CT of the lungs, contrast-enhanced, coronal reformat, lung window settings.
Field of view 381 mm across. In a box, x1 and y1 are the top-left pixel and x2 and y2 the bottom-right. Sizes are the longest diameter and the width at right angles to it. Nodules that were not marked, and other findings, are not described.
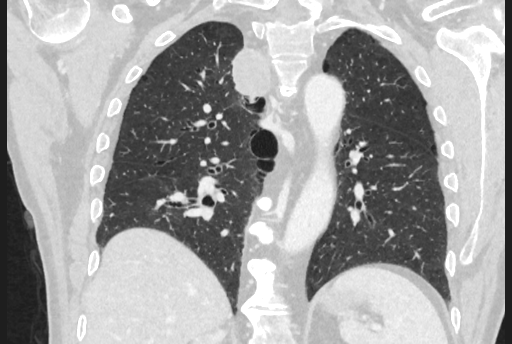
FINDINGS: Oval solid mass in the right upper lobe, about 3.8 x 2.8 cm. It is dense throughout, with no ground-glass part. Its bounding box is x1=233 y1=48 x2=271 y2=98.
Impression: Right upper lobe: solid mass, 3.8 cm.